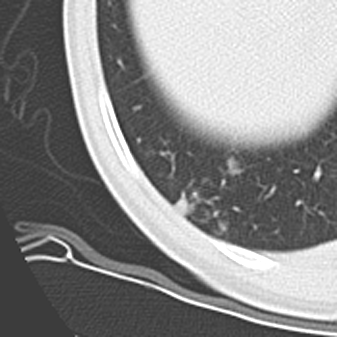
Chest CT, four magnified axial slices from top to bottom, lung window (level -600, width 1600 HU).
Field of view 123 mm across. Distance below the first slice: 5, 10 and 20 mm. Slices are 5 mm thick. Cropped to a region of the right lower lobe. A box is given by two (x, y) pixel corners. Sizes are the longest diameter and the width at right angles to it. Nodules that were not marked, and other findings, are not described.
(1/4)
At least four nodules are seen on this slice. (1) Irregular nodule or cluster of touching nodules, 12 by 9 mm, in the right lung, in contact with the chest wall pleura, within (173, 189)-(200, 220). (2) Pulmonary nodule, 5 mm, in the right lower lobe, within (204, 198)-(215, 208). (3) 10 by 6 mm irregular nodule or cluster of touching nodules in the right lower lobe, within (212, 210)-(230, 234). (4) Pulmonary nodule, 8 by 6 mm, in the right lung, within (225, 156)-(242, 178).
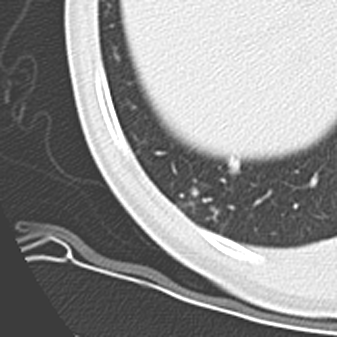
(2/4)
There are three pulmonary nodules on this slice. (1) 6 by 4 mm pulmonary nodule in the right lung, within (191, 187)-(199, 201). (2) Pulmonary nodule, 6 mm, in the right lower lobe, within (210, 206)-(222, 220). (3) 6 mm pulmonary nodule in the right lung, within (229, 160)-(242, 174).
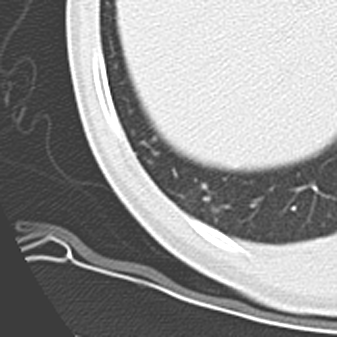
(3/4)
Pulmonary nodule in the right lower lobe, about 5 mm. Location on the image: (210, 206)-(222, 215).
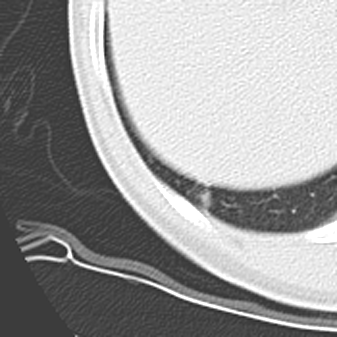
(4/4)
This slice shows a pulmonary nodule of about 8 by 6 mm in the right lower lobe. Its bounding box is (198, 189)-(213, 211).
Impression: Multiple pulmonary nodules in the right lung.